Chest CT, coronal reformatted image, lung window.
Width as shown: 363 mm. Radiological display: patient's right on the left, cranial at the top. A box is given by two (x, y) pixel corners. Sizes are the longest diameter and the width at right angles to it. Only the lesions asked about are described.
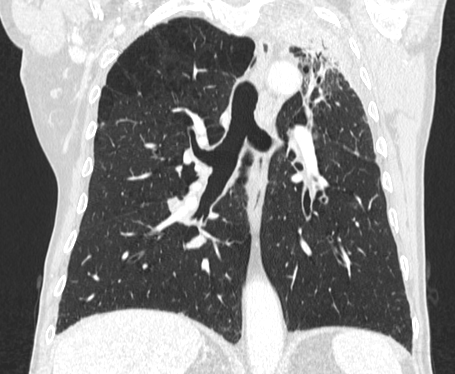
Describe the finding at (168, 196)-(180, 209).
Rounded solid nodule in the right mid zone, about 12 by 11 mm.